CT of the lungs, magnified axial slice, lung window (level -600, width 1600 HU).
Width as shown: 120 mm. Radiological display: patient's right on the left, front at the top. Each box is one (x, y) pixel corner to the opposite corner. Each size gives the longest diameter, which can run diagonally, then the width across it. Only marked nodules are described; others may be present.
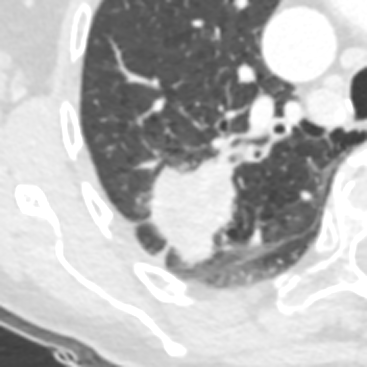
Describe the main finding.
A solid mass is seen in the lung; it measures about 3.8 x 2.8 cm on this slice.
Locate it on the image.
Its bounding box is (150, 157) to (235, 266).
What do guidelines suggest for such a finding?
A lung mass over 3 cm is treated as cancer until proven otherwise and usually needs PET/CT and tissue sampling.